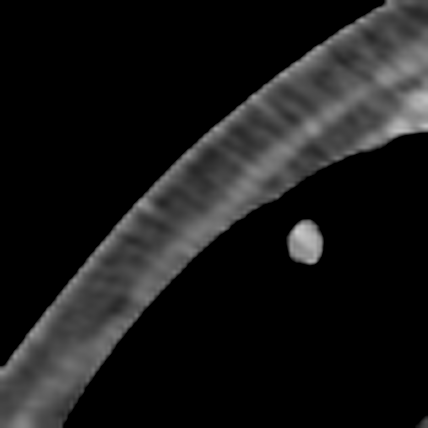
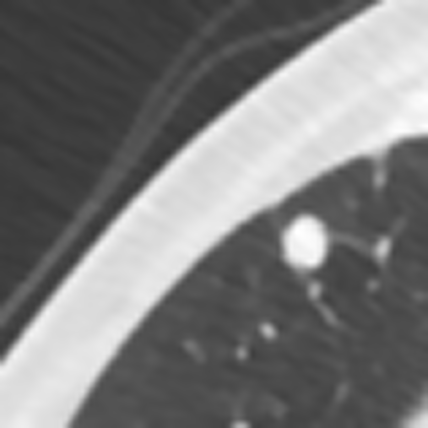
CT of the lungs, magnified transverse slice, mediastinal window, then lung window.
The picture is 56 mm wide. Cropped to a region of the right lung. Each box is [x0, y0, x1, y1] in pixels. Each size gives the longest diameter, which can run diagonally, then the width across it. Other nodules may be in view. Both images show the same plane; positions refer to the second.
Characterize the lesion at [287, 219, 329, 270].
Solid nodule in the right lung, peripheral, about 0.7 x 0.5 cm. It is of uniform soft-tissue density and hides the vessels within it. Distance to the pleura is about 3 mm.